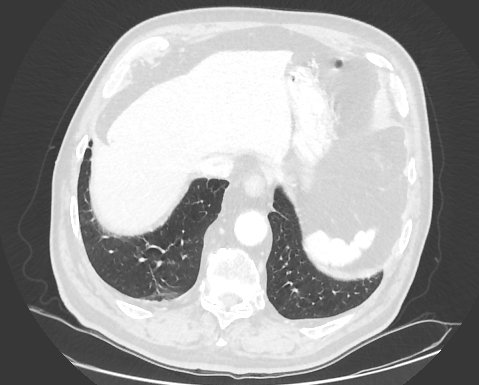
CT of the chest, contrast-enhanced, axial slice, lung window (level -600, width 1500 HU).
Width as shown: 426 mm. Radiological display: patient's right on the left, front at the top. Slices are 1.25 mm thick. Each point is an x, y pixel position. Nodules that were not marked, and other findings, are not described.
A nodule is seen in the lower zone of the left lung; it measures about 0.5 x 0.3 cm on this slice. It lies at (287, 247).